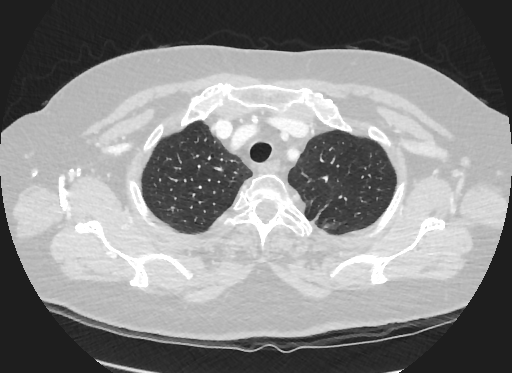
CT of the chest, contrast-enhanced, six axial slices from top to bottom, lung window (level -450, width 1500 HU).
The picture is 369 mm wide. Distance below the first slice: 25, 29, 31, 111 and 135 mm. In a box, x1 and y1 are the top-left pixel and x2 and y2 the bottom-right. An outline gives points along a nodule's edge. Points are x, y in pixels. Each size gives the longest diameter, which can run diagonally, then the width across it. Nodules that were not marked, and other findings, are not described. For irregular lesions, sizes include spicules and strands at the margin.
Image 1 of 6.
No nodule is recorded at this level.
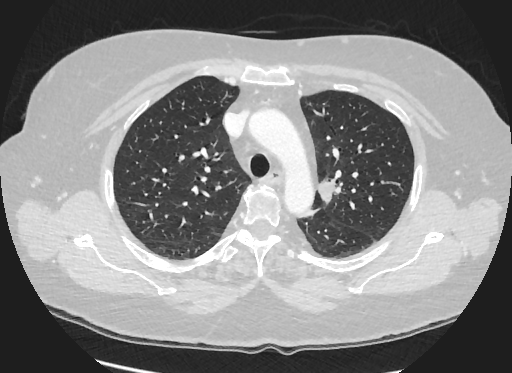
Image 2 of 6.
Solid nodule in the left upper lobe, about 1.9 x 1.1 cm. It is dense throughout, with no ground-glass part. Location on the image: x1=319 y1=179 x2=335 y2=203.
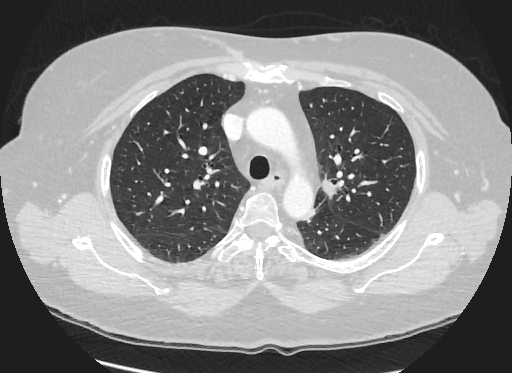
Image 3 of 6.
This slice shows a solid nodule of about 1.5 x 1.0 cm in the left upper lobe. It lies within x1=323 y1=179 x2=336 y2=199.
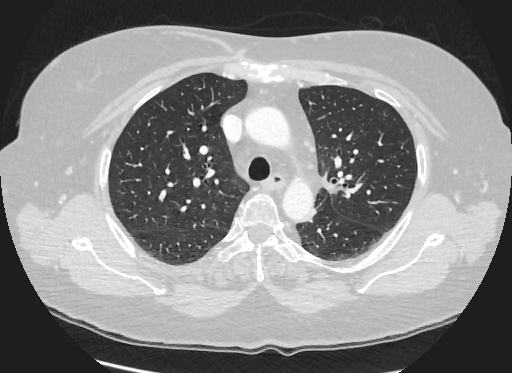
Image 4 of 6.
Solid nodule in the left upper lobe, about 1.6 x 1.1 cm. Outline: 326,173 326,175 322,179 324,186 330,192 336,192 341,187 337,187 328,183 327,173.
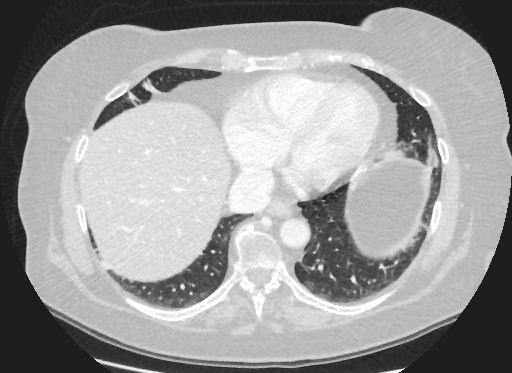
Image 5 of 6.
No marked nodule on this slice.
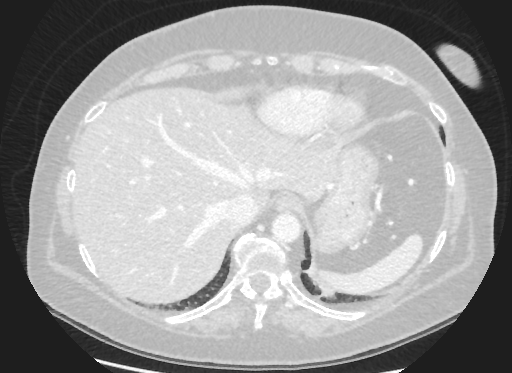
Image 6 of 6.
A solid nodule is seen in the left lower lung; it measures about 1.0 x 0.8 cm on this slice. Location on the image: x1=321 y1=289 x2=334 y2=297.
Summary: Two nodules are seen on these slices in the left lung.